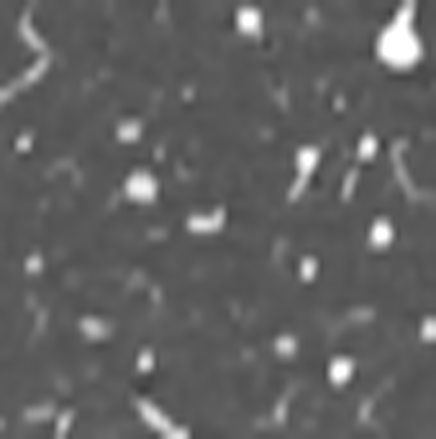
CT of the chest, targeted coronal reconstruction, lung window.
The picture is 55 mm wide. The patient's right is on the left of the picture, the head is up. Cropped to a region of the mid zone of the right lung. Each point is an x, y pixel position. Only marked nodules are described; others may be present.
- Findings: This plane shows a pulmonary nodule of about 0.4 x 0.4 cm in the mid zone of the right lung.
- Position: It lies at (142, 186).